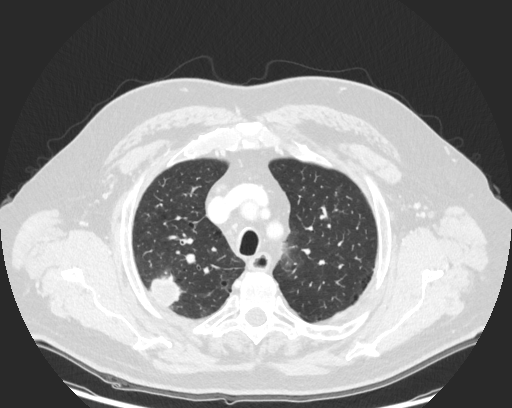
Chest CT, contrast-enhanced, an overview slice, then enlarged views.
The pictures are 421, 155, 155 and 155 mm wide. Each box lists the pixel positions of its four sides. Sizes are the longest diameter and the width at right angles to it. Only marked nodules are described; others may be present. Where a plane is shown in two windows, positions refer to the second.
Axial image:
This slice shows a solid nodule of about 27 by 27 mm in the upper zone of the right lung, posteriorly, in contact with the chest wall pleura. Its bounding box is left=150, top=274, right=182, bottom=306.
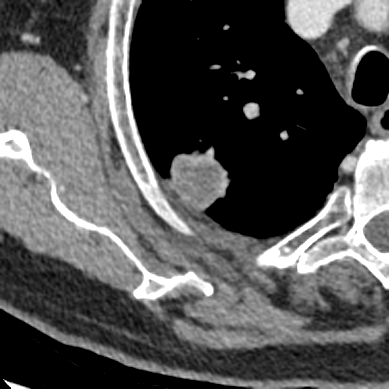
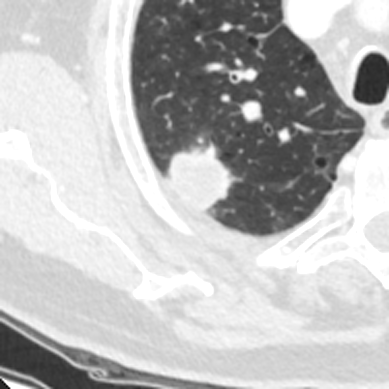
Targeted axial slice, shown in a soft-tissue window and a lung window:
The nodule measures about 27 by 27 mm here. On the soft-tissue window it remains visible, about 50 HU. It lies within left=168, top=143, right=234, bottom=210.
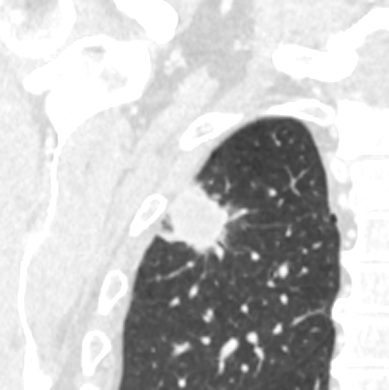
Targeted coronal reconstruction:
The nodule measures about 30 by 29 mm here. Its bounding box is left=160, top=181, right=233, bottom=256.
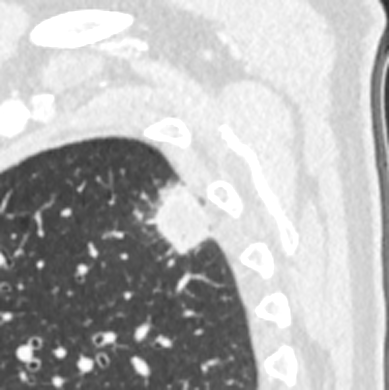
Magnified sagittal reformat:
About 31 by 23 mm here. It lies within left=151, top=181, right=210, bottom=256.
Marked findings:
Solid nodule in the right upper lung. It measures 27 by 27 mm on its widest slice and 30 mm from top to bottom, volume about 8.6 mL.